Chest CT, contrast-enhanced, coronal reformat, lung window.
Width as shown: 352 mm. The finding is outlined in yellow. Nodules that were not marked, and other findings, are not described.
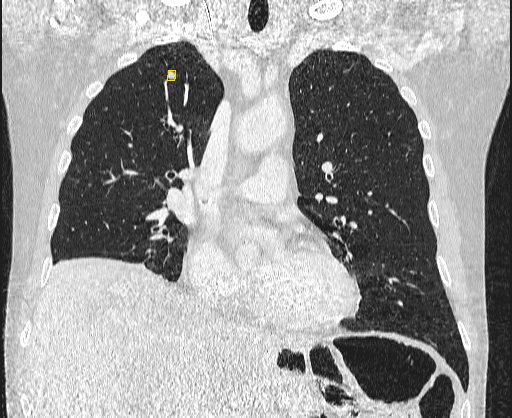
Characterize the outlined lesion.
There is a solid nodule in the right upper lobe, measuring about 0.6 x 0.5 cm.